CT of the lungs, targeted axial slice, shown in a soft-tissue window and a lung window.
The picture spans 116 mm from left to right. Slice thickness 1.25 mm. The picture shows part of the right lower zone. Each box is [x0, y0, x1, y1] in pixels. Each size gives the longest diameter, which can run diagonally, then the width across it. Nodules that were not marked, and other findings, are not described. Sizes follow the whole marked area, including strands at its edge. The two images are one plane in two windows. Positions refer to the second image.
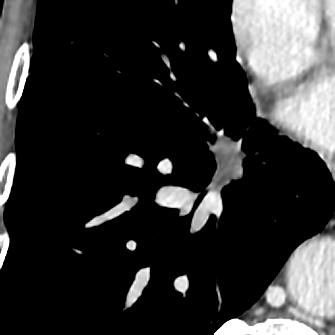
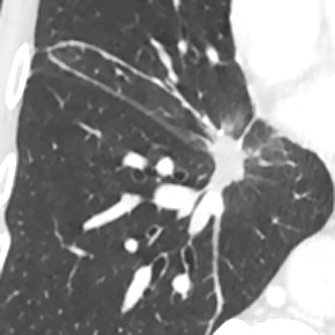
There is a solid lung nodule in the lower zone of the right lung, measuring about 2.2 x 1.4 cm. It is dense throughout, with no ground-glass part. On the soft-tissue window it remains visible, about 20 HU. Its bounding box is [209, 131, 246, 192].